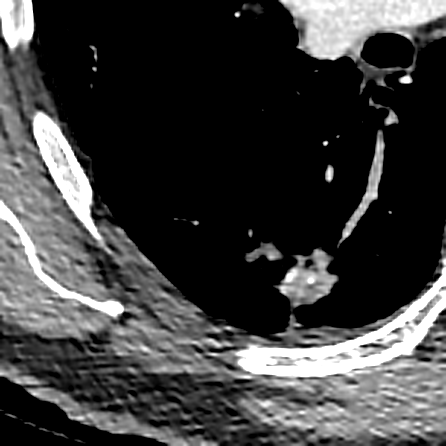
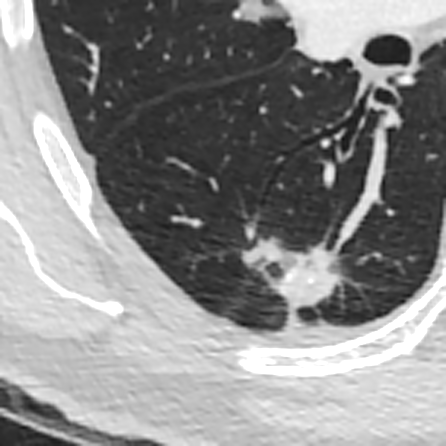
CT of the chest, multiplanar views of a pulmonary nodule.
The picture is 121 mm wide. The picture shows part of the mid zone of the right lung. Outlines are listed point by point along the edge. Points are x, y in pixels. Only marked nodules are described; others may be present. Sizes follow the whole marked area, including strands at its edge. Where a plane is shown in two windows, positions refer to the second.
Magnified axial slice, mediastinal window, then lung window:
An irregular nodule or cluster of touching nodules is seen in the right mid zone; it measures about 2.8 x 2.0 cm on this slice. It is dense throughout, with no ground-glass part. On the soft-tissue window it remains visible, about 50 HU. Its edge follows 242,258 252,267 262,261 283,264 282,276 271,286 290,311 329,301 343,280 334,271 337,258 324,245 285,251 275,242 264,242.
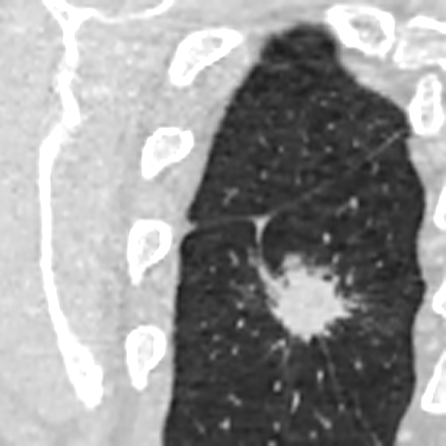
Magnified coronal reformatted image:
Solid pulmonary nodule in the right mid zone, about 2.2 x 1.9 cm. Its outline runs through 287,263 269,289 271,296 279,300 277,314 300,335 326,334 326,324 347,313 338,282 311,271 306,262.
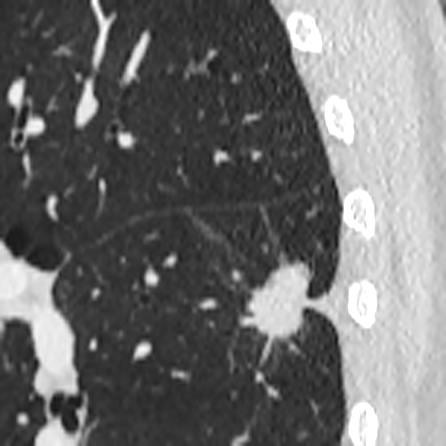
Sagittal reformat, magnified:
Solid pulmonary nodule in the right mid zone, about 2.2 x 1.6 cm. Outline: 313,267 282,262 265,286 254,291 251,306 254,319 262,330 271,335 288,335 296,329 309,301.
Summary: Solid pulmonary nodule in the right mid zone. It has a volume of about 3.7 mL and a craniocaudal extent of 20 mm.